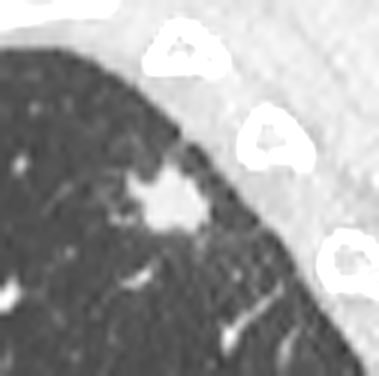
CT of the chest, targeted sagittal reformatted image, lung window settings.
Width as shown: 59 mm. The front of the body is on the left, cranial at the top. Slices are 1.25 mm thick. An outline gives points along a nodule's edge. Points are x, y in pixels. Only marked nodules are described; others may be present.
This plane shows a solid nodule of about 1.3 x 1.0 cm in the lung. Its outline runs through 134,188 142,215 155,231 199,231 212,219 211,202 183,177 155,176.